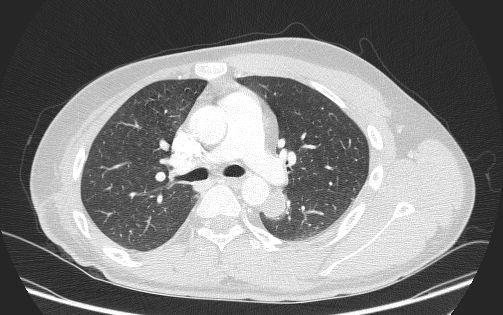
Chest CT, contrast-enhanced, whole-chest slice followed by magnified views.
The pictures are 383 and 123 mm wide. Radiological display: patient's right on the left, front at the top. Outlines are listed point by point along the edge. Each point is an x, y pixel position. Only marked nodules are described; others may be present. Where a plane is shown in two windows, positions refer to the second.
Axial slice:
This slice shows an ovoid solid nodule of about 2.4 x 1.7 cm in the left mid lung, posteriorly, against the mediastinum or hilum. Its outline runs through (281, 189) (278, 189) (274, 192) (262, 207) (263, 212) (267, 216) (278, 216) (285, 209) (285, 198).
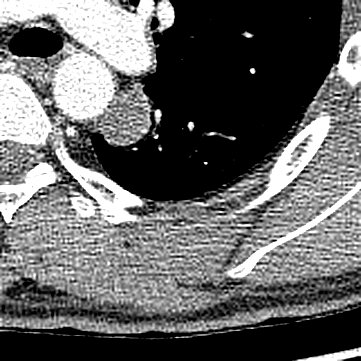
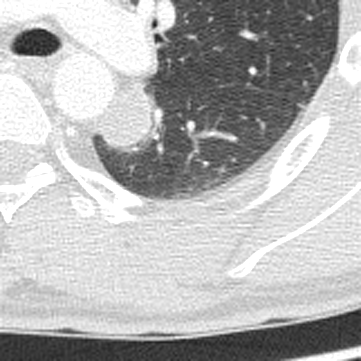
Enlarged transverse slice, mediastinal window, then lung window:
An oval solid nodule is seen in the mid zone of the left lung, abutting the mediastinal or hilar structures; it measures about 2.4 x 1.7 cm on this slice. It is of soft-tissue attenuation, about 50 HU. Its outline runs through (142, 83) (135, 83) (126, 90) (99, 124) (101, 135) (111, 145) (134, 145) (151, 129) (151, 103).
Summary: Solid nodule in the left mid zone, up to 2.4 cm on these images.